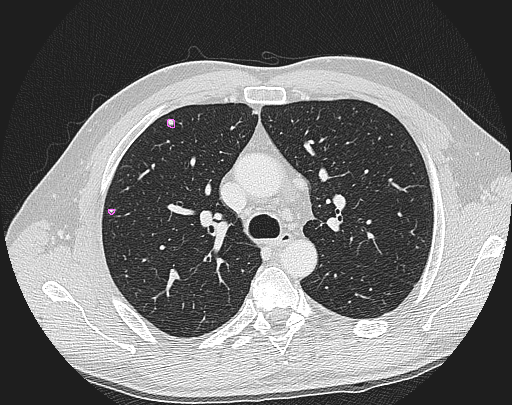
CT of the lungs with intravenous contrast, transverse slice through the upper lungs, lung window (level -450, width 1500 HU).
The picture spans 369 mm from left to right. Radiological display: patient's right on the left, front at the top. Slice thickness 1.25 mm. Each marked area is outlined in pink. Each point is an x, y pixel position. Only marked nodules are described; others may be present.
On this image: Two nodules are seen on this slice. (1) Nodule, 3 mm, in the right upper lung, peripheral, at (111, 211). (2) 5 mm nodule in the right upper lung, anteriorly, close to the pleura, at (171, 123).
Conclusion: Multiple pulmonary nodules in the right lung, up to 5 mm here.